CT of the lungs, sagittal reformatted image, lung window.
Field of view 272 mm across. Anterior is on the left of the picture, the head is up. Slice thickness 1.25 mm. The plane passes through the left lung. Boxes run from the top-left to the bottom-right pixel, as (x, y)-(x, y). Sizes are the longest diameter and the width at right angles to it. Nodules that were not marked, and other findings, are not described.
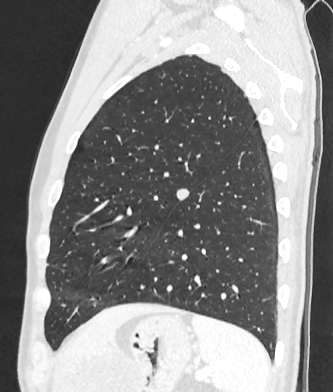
Description: There is a round solid pulmonary nodule in the left mid lung, measuring about 11 by 10 mm. It is dense throughout, with no ground-glass part. Its bounding box is (177, 188)-(189, 200).
Impression: 11 mm solid pulmonary nodule in the left mid zone.